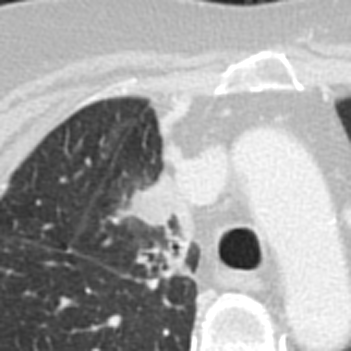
CT of the chest, series of eight enlarged axial images, cranial to caudal, lung window.
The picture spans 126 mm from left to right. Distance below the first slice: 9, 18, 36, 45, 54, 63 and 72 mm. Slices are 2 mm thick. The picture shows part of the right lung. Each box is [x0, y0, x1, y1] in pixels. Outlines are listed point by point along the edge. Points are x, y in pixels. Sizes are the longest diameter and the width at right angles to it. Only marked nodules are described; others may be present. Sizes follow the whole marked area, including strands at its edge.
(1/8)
This slice shows a solid mass of about 2.0 x 1.5 cm in the right lung. It lies within [131, 174, 173, 226].
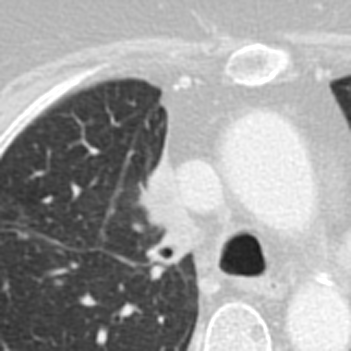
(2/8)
It measures about 3.9 x 2.0 cm on this slice. It is of uniform soft-tissue density and hides the vessels within it. It lies within [142, 153, 201, 260].
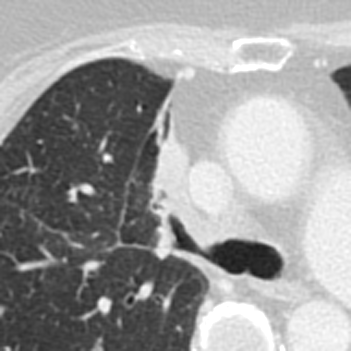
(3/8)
About 4.3 x 1.3 cm here. Position: [159, 130, 202, 245].
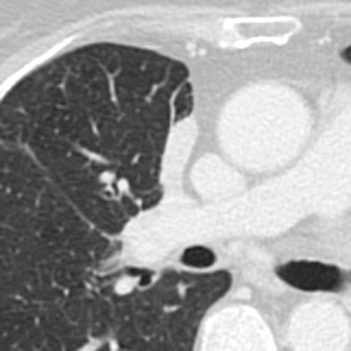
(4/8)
About 3.0 x 1.2 cm here. Location on the image: [161, 114, 197, 197].
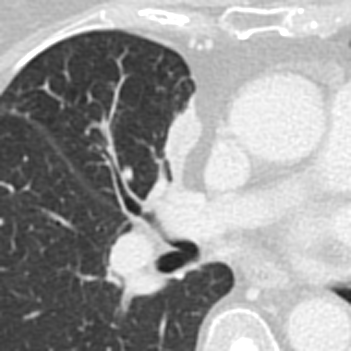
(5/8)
About 3.3 x 1.1 cm here. Its bounding box is [170, 96, 200, 186].
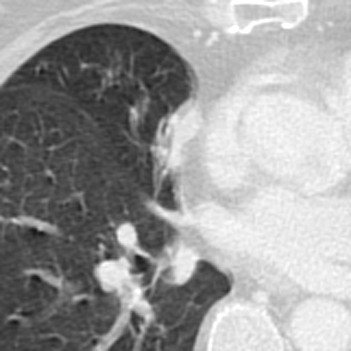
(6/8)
It measures about 2.5 x 0.8 cm on this slice. It is larger on the slices above. Its outline runs through 197,103 194,103 194,107 174,135 171,167 177,165 182,147 200,128 200,107.
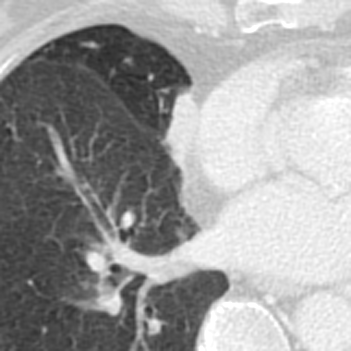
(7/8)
At this level it is about 2.8 x 1.0 cm. It is larger on the slices above. It lies within [170, 94, 197, 170].
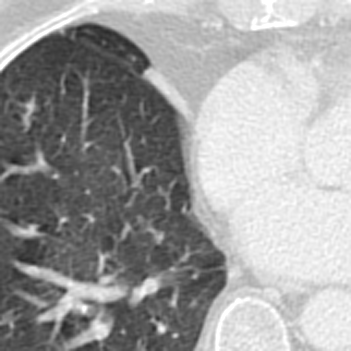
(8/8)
At this level it is about 2.3 x 0.5 cm. It is larger on the slices above. Its outline runs through 149,72 147,74 149,80 190,119 189,108 176,89 165,79.
Impression: Solid mass in the right lung, up to 4.3 cm on these images.